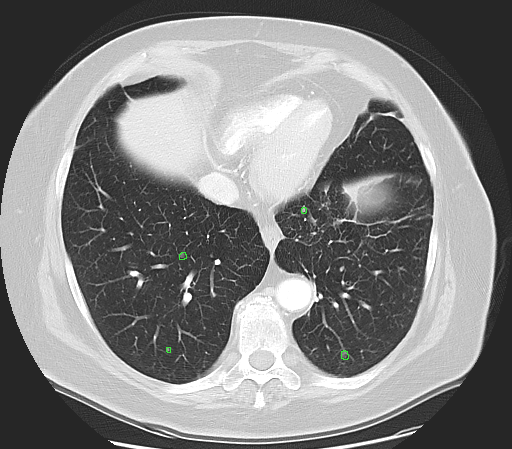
CT of the chest, transverse slice, lung window (level -500, width 1500 HU).
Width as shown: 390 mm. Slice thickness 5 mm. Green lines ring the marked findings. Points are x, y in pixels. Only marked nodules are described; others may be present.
Description: Four nodules are seen on this slice. (1) 3 mm pulmonary nodule in the lower zone of the right lung, posteriorly, surrounded by aerated lung, at (168, 349). (2) 5 mm pulmonary nodule in the right lower zone, surrounded by aerated lung, at (182, 256). (3) Pulmonary nodule, 4 mm, in the left lower zone, surrounded by aerated lung, at (303, 210). (4) 6 mm pulmonary nodule in the left lower lung, posterior, at (344, 354).
IMPRESSION: Four pulmonary nodules in both lungs, the largest 6 mm on this slice.